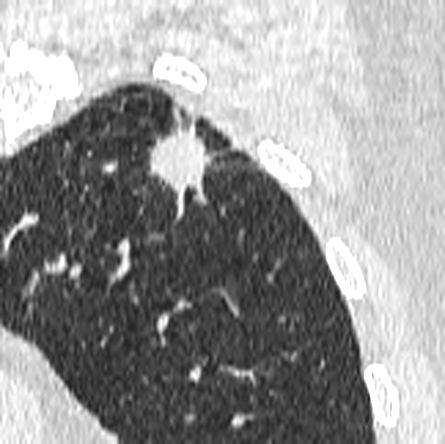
CT of the chest, coronal reformatted image, magnified, lung window.
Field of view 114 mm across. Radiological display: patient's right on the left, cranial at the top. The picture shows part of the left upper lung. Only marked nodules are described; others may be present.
Description: This plane shows a solid pulmonary nodule of about 20 by 16 mm in the left upper lung.